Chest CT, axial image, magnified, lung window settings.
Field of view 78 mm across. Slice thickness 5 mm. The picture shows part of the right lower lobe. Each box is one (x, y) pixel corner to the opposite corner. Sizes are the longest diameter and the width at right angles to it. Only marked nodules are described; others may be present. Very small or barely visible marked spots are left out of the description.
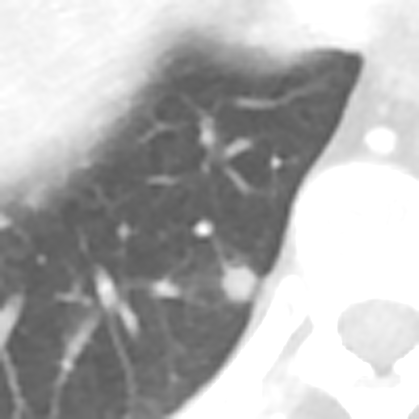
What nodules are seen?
At least two nodules are seen on this slice. (1) 6 mm lung nodule in the right lung, within (19, 189) to (49, 217). (2) Solid lung nodule, 7 mm, in the right lower lobe, within (227, 272) to (259, 305).